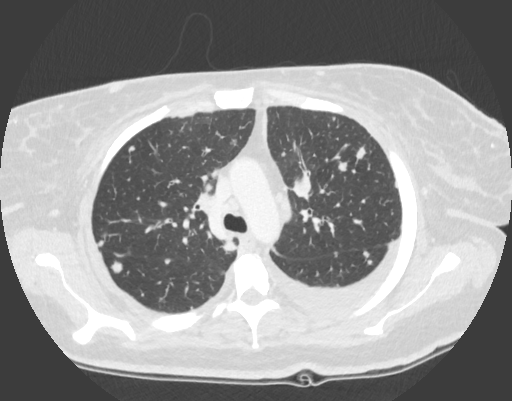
CT of the lungs, contrast-enhanced, axial image, lung window.
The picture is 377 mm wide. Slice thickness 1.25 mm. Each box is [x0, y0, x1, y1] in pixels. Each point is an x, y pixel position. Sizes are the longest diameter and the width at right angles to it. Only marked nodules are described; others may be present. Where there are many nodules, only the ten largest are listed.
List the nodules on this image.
This slice shows many nodules. (1) 6 x 4 mm lung nodule in the right lung, at (101, 243). (2) Lung nodule, 11 x 9 mm, in the right upper zone, posteriorly, within [110, 260, 122, 274]. (3) Lung nodule, 6 mm, in the right upper lung, anteriorly, subpleural, within [129, 146, 135, 153]. (4) Lung nodule, 7 mm, in the right lung, within [200, 176, 208, 184]. (5) 6 mm lung nodule in the right lung, within [205, 184, 212, 191]. (6) Lung nodule, 12 x 9 mm, in the right upper zone, against the mediastinum or hilum, within [224, 241, 238, 252]. (7) 22 x 14 mm solid lung nodule in the left upper lobe, within [293, 171, 311, 200]. (8) 9 x 7 mm lung nodule in the left lung, within [338, 161, 348, 171]. (9) Lung nodule, 11 x 6 mm, in the left upper lung, anteriorly, close to the pleura, within [357, 146, 366, 160]. (10) 10 x 6 mm cluster of touching nodules or irregular nodule in the upper zone of the left lung, posterior, subpleural, within [364, 252, 371, 264].